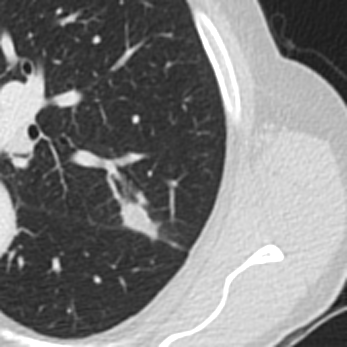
CT of the lungs, axial slice, magnified, lung window settings.
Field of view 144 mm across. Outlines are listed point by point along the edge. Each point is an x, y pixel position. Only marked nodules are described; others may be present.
Solid nodule in the lung, about 21 by 11 mm. It is of uniform soft-tissue density and hides the vessels within it. Its outline runs through 123,203 123,225 156,241 159,236 159,227 137,205.